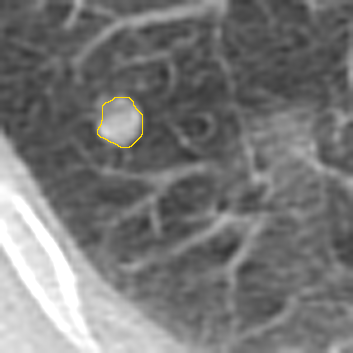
Thoracic CT, targeted axial slice, lung window (level -500, width 1500 HU).
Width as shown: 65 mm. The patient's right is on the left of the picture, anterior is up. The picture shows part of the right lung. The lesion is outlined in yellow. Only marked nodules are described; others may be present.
{"findings": "Round solid nodule in the right lung, about 0.9 x 0.8 cm.", "impression": "0.9 cm solid nodule in the right lung."}